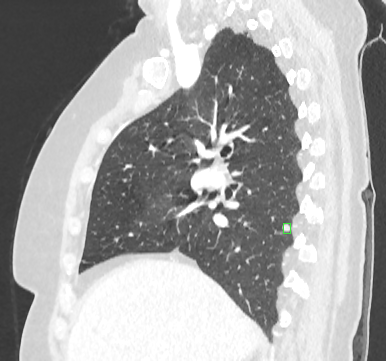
CT of the lungs, sagittal reformatted image, lung window (level -600, width 1500 HU).
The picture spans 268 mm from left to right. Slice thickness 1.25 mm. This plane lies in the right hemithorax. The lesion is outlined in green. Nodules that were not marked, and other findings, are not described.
This plane shows a pulmonary nodule of about 0.6 x 0.6 cm in the right lower zone, posteriorly.